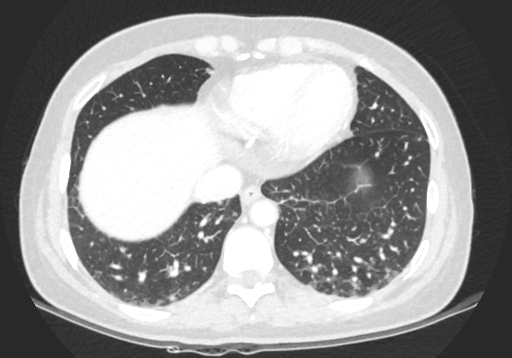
CT of the lungs, contrast-enhanced, axial slice, lung window.
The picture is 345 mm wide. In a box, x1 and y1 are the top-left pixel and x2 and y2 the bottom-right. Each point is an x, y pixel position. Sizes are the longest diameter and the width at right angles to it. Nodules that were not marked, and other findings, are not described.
On this image: Four nodules are seen on this slice. (1) Nodule, 6 mm, in the right basal zone, posteriorly, within x1=119 y1=247 x2=127 y2=254. (2) Nodule, 6 mm, in the right basal lung, posterior, against the costal pleura, within x1=169 y1=294 x2=177 y2=301. (3) Nodule, 4 mm, at (234, 214). (4) Nodule, 3 mm, in the left basal lung, at (420, 140).
Summary: Multiple pulmonary nodules in both lungs, up to 6 mm here.